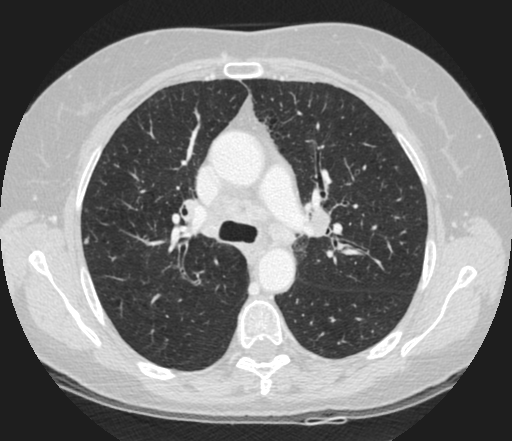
CT of the lungs, transverse slice, lung window settings.
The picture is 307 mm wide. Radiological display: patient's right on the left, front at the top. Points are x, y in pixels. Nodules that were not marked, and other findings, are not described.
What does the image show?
Nodule in the right lung, about 0.4 x 0.2 cm.
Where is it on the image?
It lies at (86, 240).